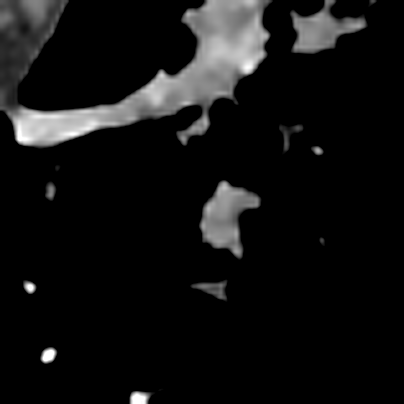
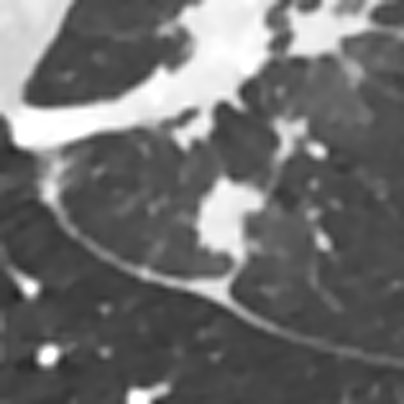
CT of the chest, targeted axial image, mediastinal window, then lung window.
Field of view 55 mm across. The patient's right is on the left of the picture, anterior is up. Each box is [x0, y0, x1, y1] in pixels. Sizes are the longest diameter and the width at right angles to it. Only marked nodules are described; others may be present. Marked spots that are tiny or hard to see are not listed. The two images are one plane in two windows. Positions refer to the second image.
This slice shows a solid nodule of about 1.2 x 0.8 cm in the lung, surrounded by aerated lung. It is of uniform soft-tissue density and hides the vessels within it. Location on the image: [205, 176, 259, 265].